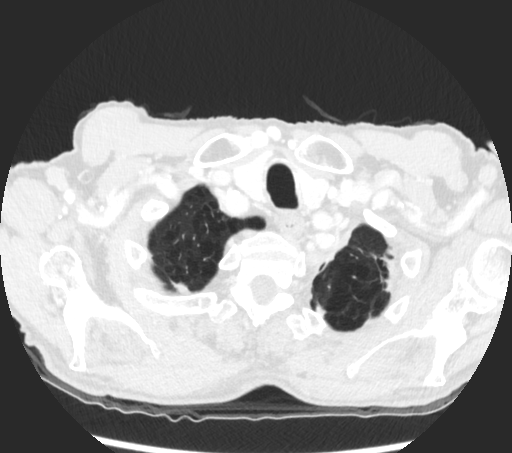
Chest CT, whole-chest slice followed by magnified views.
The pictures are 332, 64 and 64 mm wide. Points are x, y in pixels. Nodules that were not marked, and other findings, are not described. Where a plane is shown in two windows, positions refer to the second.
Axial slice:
A solid nodule is seen in the right upper lobe, posteriorly, abutting the pleura; it measures about 1.2 x 0.6 cm on this slice. It lies at (181, 289).
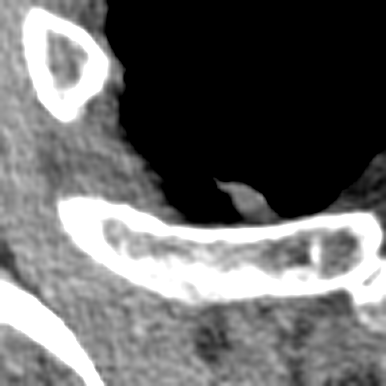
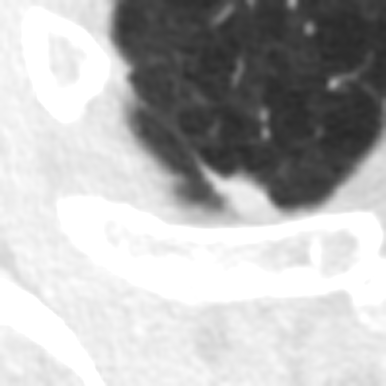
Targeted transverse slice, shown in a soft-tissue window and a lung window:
This slice shows a solid nodule of about 1.2 x 0.6 cm in the lung, in contact with the chest wall pleura.
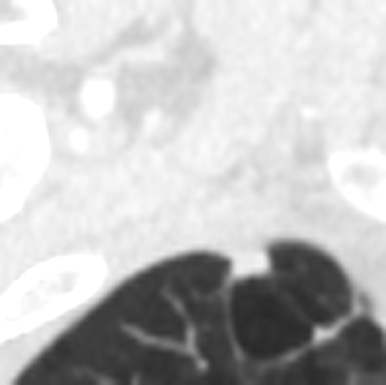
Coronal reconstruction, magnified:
This plane shows a solid nodule of about 0.8 x 0.7 cm in the lung. It lies at (247, 261).
Conclusion: Solid nodule in the right upper lobe. It has a volume of about 170 mm³ and a craniocaudal extent of 5 mm.